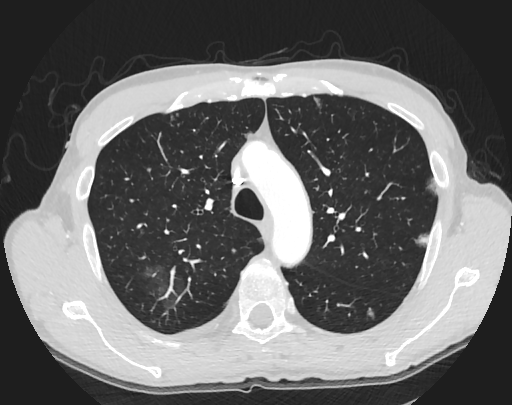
CT of the chest, transverse slice, lung window.
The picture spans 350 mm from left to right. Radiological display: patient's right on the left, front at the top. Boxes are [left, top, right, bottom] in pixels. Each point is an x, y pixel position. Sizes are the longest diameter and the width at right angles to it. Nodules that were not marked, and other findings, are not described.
There are seven pulmonary nodules on this slice. (1) Nodule, 0.3 x 0.2 cm, in the right upper zone, surrounded by aerated lung, at (149, 170). (2) 0.4 x 0.3 cm nodule in the right upper zone, surrounded by aerated lung, at (234, 251). (3) Nodule, 0.6 x 0.4 cm, anterior, within [246, 131, 253, 138]. (4) 0.6 x 0.4 cm nodule in the left upper lung, anterior, peripheral, within [314, 97, 320, 105]. (5) 0.9 x 0.5 cm nodule in the left upper zone, posteriorly, peripheral, within [367, 308, 374, 320]. (6) 1.2 x 1.0 cm nodule in the left upper zone, abutting the pleura, within [416, 233, 429, 248]. (7) Nodule, 1.3 x 0.7 cm, in the left upper lung, against the costal pleura, within [426, 176, 437, 194].